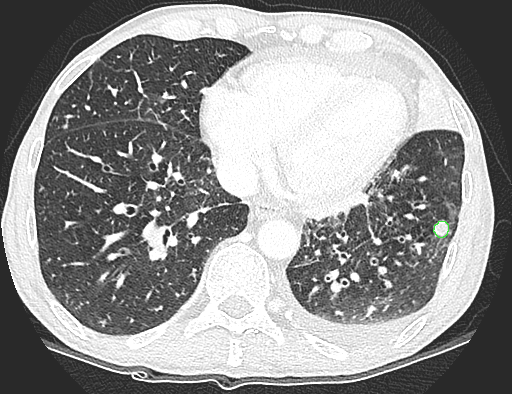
CT of the lungs, contrast-enhanced, transverse slice, lung window (level -550, width 1400 HU).
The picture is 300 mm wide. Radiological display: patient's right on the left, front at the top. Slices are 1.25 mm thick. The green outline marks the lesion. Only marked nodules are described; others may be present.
- Findings: A solid nodule is seen in the left lung, peripheral; it measures about 9 mm on this slice.